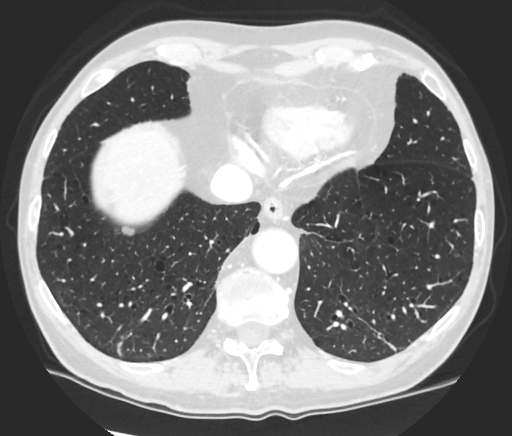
CT of the chest, axial slice, lung window settings.
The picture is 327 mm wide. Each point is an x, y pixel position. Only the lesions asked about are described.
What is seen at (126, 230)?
Ovoid nodule in the right lower lobe, about 8 x 5 mm.